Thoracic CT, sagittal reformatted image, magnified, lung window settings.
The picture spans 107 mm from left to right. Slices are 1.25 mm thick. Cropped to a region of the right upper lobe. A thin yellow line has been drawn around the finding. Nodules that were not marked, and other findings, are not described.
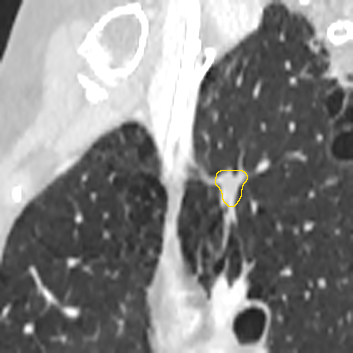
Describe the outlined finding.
Solid nodule in the right upper lobe, about 10 by 8 mm.
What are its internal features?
It is dense throughout, with no ground-glass part.